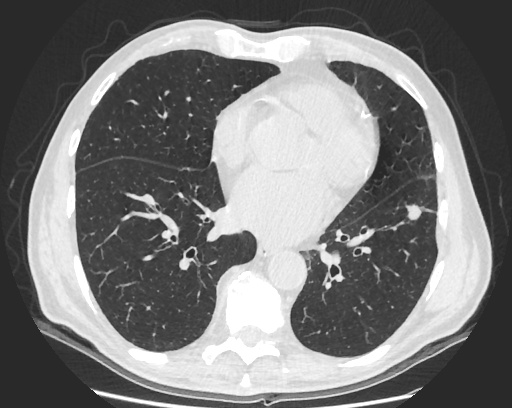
CT of the lungs without contrast, axial image, lung window.
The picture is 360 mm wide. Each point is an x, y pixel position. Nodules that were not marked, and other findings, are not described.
Solid nodule in the left lower zone, about 13 by 11 mm. It lies at (414, 211).